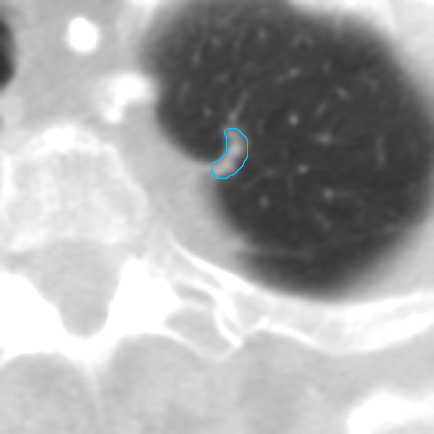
CT of the chest, magnified axial slice, lung window (level -450, width 1500 HU).
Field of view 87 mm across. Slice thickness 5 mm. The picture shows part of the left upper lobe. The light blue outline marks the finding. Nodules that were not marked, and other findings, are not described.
Description: A cluster of touching nodules or irregular nodule is seen in the left upper lobe, away from the chest wall; it measures about 1.0 x 0.5 cm on this slice.